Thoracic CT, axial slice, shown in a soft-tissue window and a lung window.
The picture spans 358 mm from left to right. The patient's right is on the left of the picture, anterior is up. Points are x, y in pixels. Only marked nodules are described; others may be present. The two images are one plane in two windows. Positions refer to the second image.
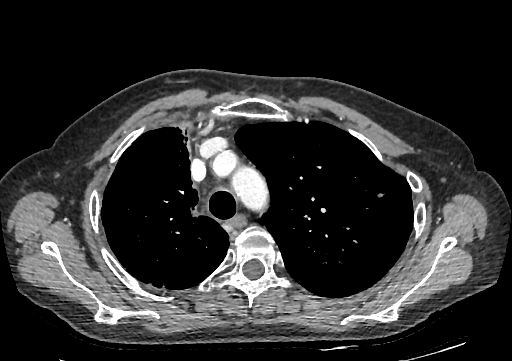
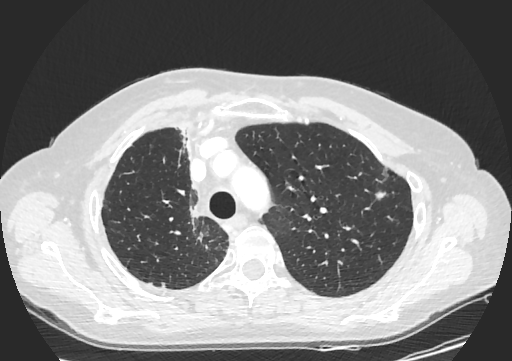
Findings: A pulmonary nodule is seen in the left upper lobe; it measures about 9 x 7 mm on this slice. Position: (380, 195).
IMPRESSION: Pulmonary nodule in the left upper lobe, 9 mm.